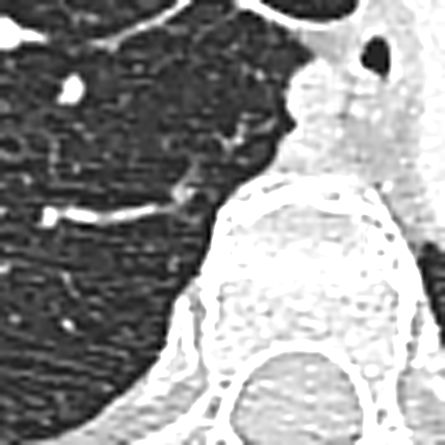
CT of the chest, axial slice, magnified, lung window (level -500, width 1500 HU).
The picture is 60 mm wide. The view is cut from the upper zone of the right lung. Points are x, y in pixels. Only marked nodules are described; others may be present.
Description: There is a pulmonary nodule in the right upper zone, measuring about 3 mm. Position: (183, 193).